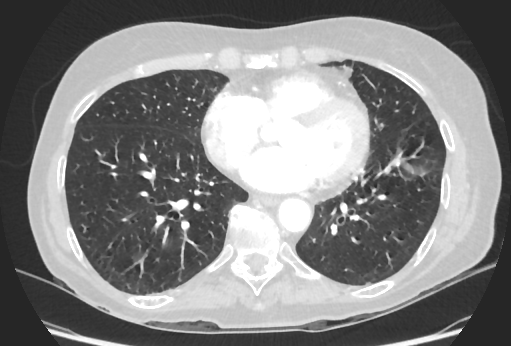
Thoracic CT, contrast-enhanced, six axial slices from top to bottom, lung window (level -500, width 1500 HU).
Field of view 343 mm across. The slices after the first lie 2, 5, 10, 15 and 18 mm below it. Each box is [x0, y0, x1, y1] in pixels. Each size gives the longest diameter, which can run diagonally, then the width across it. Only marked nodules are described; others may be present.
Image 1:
There is a solid lung nodule in the left lower lung, measuring about 10 x 5 mm. This slice passes near its upper edge. Position: [403, 162, 414, 172].
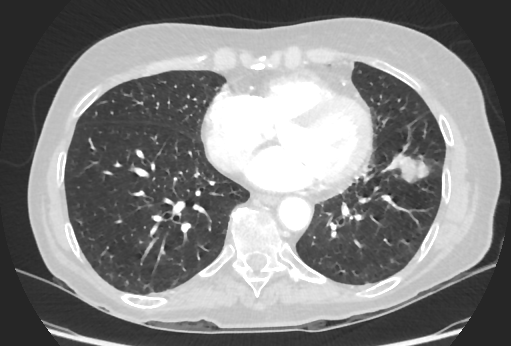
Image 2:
This slice shows a lobulated or irregular solid lung nodule of about 30 x 18 mm in the left lower zone. It is of uniform soft-tissue density and hides the vessels within it. Its bounding box is [386, 155, 429, 183].
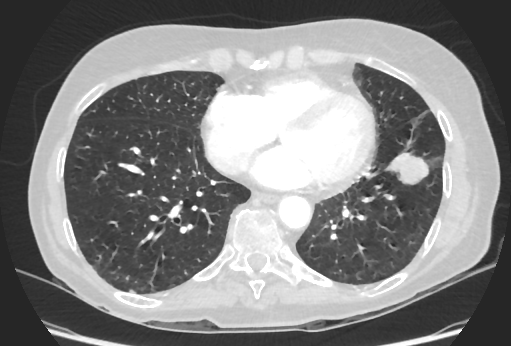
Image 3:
A solid lung nodule is seen in the left lower zone; it measures about 26 x 20 mm on this slice. Its bounding box is [389, 153, 427, 183].
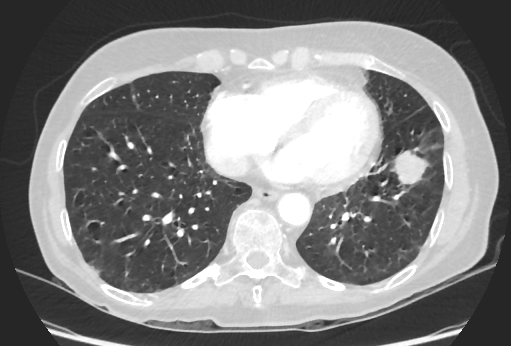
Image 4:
This slice shows a solid lung nodule of about 22 x 21 mm in the left lower zone. Position: [395, 151, 425, 183].
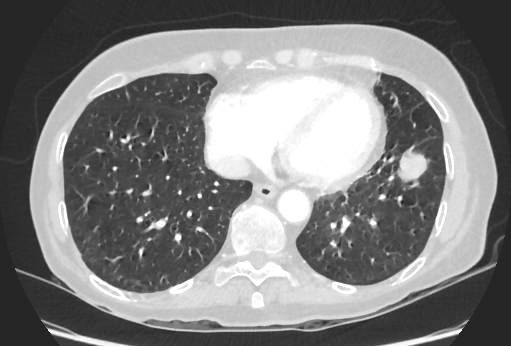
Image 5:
There is a solid lung nodule in the left lower zone, measuring about 22 x 18 mm. Its bounding box is [399, 147, 425, 179].
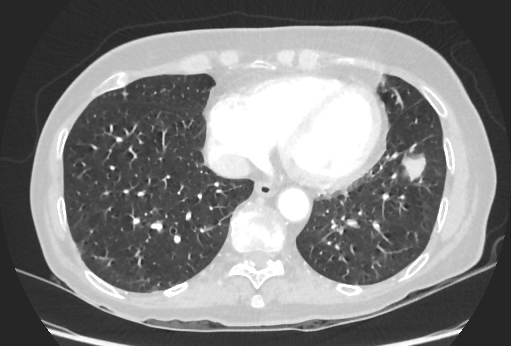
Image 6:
A solid lung nodule is seen in the lower zone of the left lung; it measures about 17 x 14 mm on this slice. It is larger on the slices above. Location on the image: [403, 158, 424, 179].
Conclusion: Solid lung nodule in the lower zone of the left lung, up to 30 mm on these images.